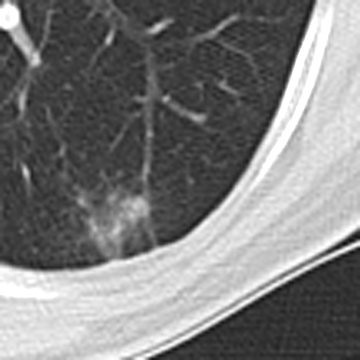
CT of the lungs, magnified axial slice, lung window (level -500, width 1500 HU).
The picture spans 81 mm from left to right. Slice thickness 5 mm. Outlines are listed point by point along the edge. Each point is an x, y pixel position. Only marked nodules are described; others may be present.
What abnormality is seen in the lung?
There is a nodule in the lung, measuring about 1.7 x 1.2 cm.
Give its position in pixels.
Its edge follows 148,192 129,200 121,190 115,190 90,214 90,227 104,255 122,252 139,224 155,212.